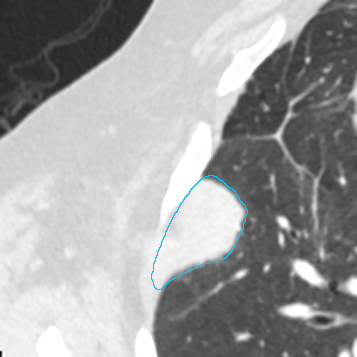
CT of the chest, enlarged transverse slice, lung window settings.
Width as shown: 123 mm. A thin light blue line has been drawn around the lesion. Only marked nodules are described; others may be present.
This slice shows a solid mass of about 43 by 22 mm in the lung, in contact with the chest wall pleura. It is dense throughout, with no ground-glass part.